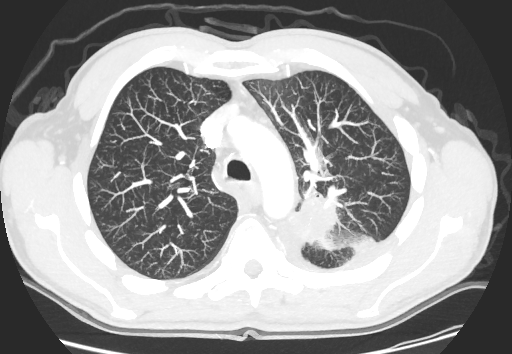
CT of the lungs, axial MIP over 10 mm, lung window.
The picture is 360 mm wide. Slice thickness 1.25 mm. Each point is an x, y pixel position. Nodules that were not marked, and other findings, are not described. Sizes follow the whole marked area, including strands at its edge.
This projection shows a solid mass of about 8.1 x 5.8 cm in the left lung, posterior. Position: (311, 220).